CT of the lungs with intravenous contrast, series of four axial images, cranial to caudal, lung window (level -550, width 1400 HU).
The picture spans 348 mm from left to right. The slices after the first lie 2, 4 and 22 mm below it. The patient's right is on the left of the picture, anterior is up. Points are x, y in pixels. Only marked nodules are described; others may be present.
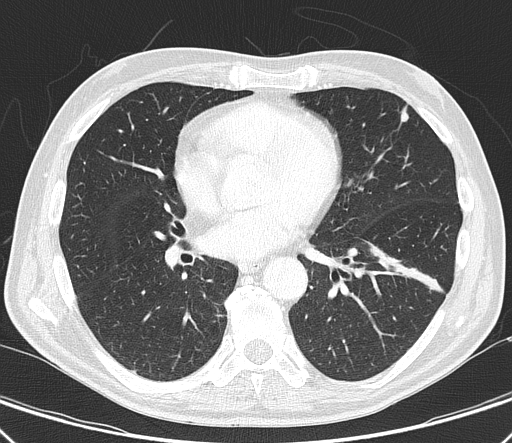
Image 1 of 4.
Ovoid solid nodule in the left lung, anteriorly, about 0.7 x 0.5 cm. It is of uniform soft-tissue density and hides the vessels within it. Location on the image: (405, 117).
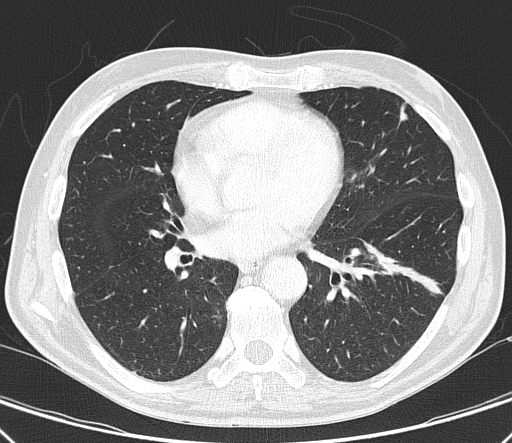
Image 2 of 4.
There is a solid nodule in the left lung, anterior, measuring about 0.6 x 0.5 cm. Location on the image: (404, 116).
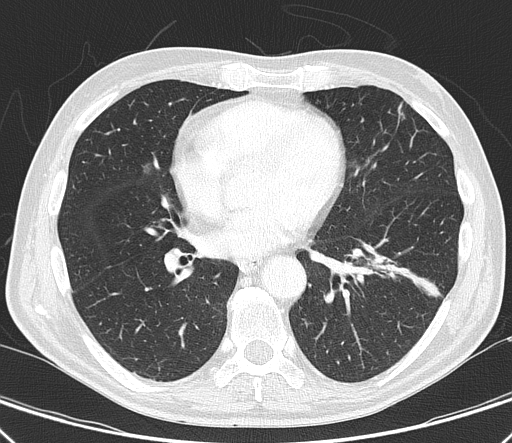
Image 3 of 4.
This slice shows a solid nodule of about 0.5 x 0.3 cm in the left lung, anteriorly. It is larger on the slices above. Position: (404, 116).
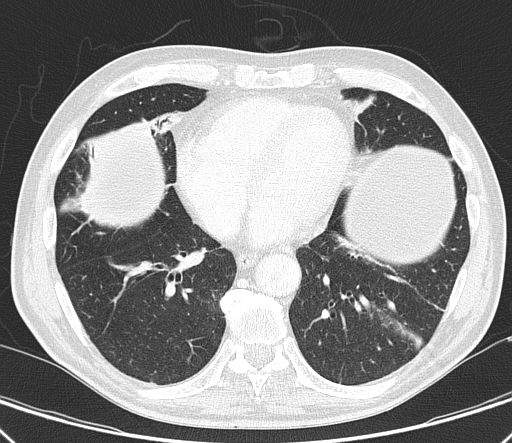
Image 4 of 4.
No nodule is recorded at this level.
Impression: Solid nodule in the left lung, up to 0.7 cm on these images.